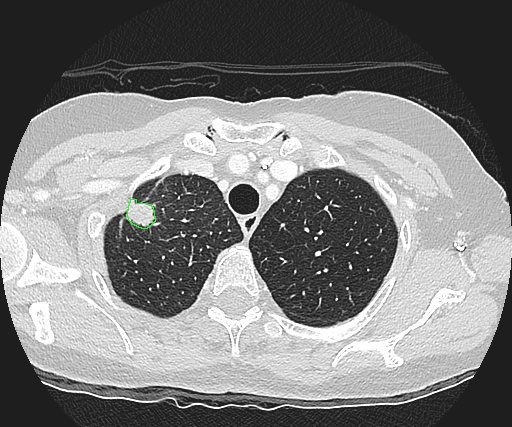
CT of the chest, contrast-enhanced, transverse slice at the level of the upper lung zones, lung window settings.
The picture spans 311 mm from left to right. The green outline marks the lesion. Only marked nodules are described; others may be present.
Description: Solid nodule in the right upper lung, subpleural, about 19 by 16 mm. It is dense throughout, with no ground-glass part.